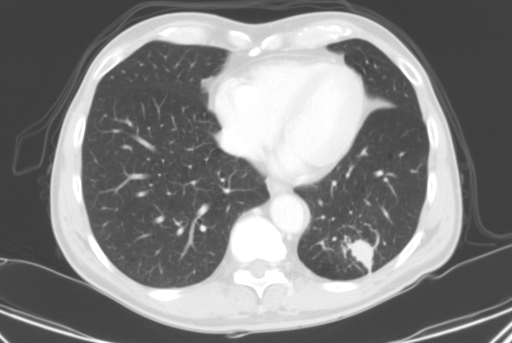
CT of the lungs, contrast-enhanced, four axial slices from top to bottom, lung window.
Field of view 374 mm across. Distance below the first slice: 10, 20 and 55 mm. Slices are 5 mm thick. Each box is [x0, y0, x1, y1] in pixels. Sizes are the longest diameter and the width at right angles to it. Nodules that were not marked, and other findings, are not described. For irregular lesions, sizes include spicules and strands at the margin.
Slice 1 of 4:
A solid mass is seen in the left lung, posterior; it measures about 26 x 14 mm on this slice. Location on the image: [348, 241, 372, 273].
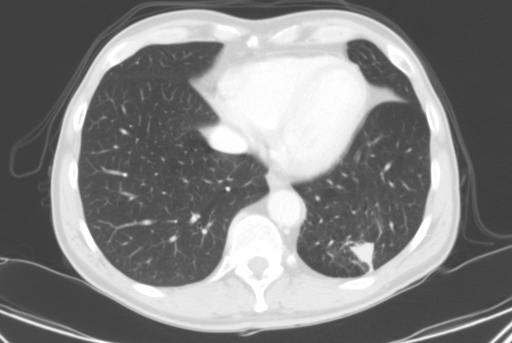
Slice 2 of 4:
At this level it is about 25 x 16 mm. Location on the image: [351, 244, 373, 274].
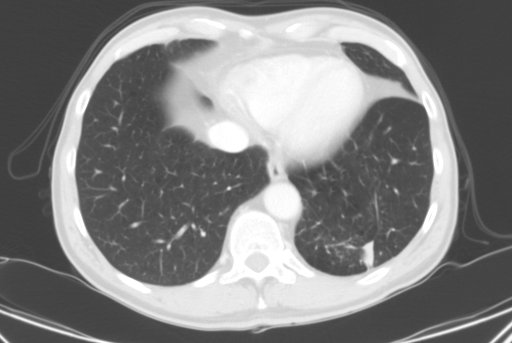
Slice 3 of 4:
About 16 x 7 mm here. Position: [365, 244, 372, 265].
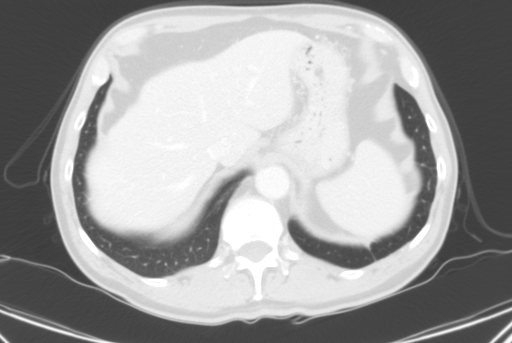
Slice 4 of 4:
No nodule is marked on this slice.
Conclusion: Mass in the left lung, up to 26 mm on these images.